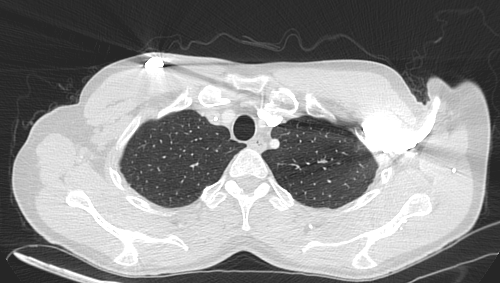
Thoracic CT, contrast-enhanced, axial image, lung window.
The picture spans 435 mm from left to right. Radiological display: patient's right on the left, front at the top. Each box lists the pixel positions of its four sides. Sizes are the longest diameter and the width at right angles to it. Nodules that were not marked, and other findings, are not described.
A solid lung nodule is seen in the left upper lobe; it measures about 0.6 x 0.4 cm on this slice. This slice passes near its lower edge. Location on the image: left=320, top=159, right=327, bottom=163.